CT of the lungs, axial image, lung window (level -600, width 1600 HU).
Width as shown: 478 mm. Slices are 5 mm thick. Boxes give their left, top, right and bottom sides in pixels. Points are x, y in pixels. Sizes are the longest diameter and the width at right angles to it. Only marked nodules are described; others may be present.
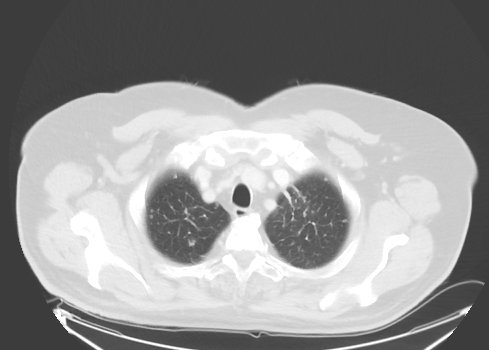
This slice shows at least seven nodules. (1) 10 x 5 mm irregular nodule or cluster of touching nodules in the right upper lung, peripheral, at (152, 211). (2) 4 mm nodule in the right upper zone, away from the chest wall, at (168, 232). (3) Nodule, 5 mm, in the right upper zone, anterior, subpleural, at (175, 177). (4) 7 x 5 mm nodule in the upper zone of the right lung, posteriorly, within left=189, top=241, right=196, bottom=245. (5) Nodule, 6 mm, in the right upper lung, against the mediastinum or hilum, at (217, 204). (6) 5 mm nodule in the upper zone of the left lung, anteriorly, against the costal pleura, at (326, 179). (7) 6 x 4 mm nodule in the left upper lung, within left=342, top=219, right=348, bottom=222.